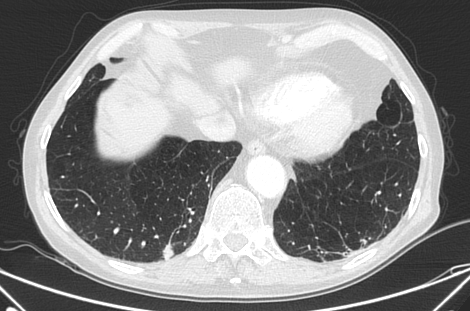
Chest CT, axial slice at the level of the lower lung zones, lung window.
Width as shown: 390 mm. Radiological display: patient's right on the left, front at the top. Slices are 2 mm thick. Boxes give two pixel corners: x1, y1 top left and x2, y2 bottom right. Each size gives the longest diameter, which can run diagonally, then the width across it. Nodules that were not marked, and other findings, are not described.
FINDINGS: Solid nodule in the right lower lung, posteriorly, about 15 by 10 mm. It lies within x1=163 y1=242 x2=174 y2=259.